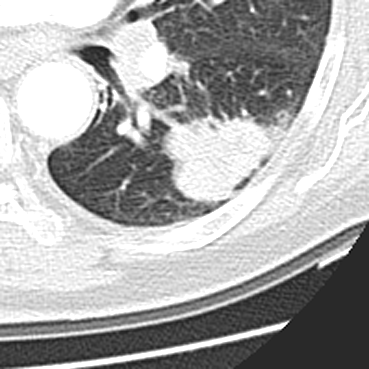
Thoracic CT, enlarged axial image, lung window settings.
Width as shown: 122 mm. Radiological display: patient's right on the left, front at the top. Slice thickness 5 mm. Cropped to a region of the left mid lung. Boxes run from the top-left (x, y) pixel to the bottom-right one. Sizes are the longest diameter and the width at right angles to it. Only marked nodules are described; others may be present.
This slice shows a solid lung mass of about 40 by 28 mm in the mid zone of the left lung, in contact with the chest wall pleura. It is of uniform soft-tissue density and hides the vessels within it. Position: (162, 117) to (281, 201).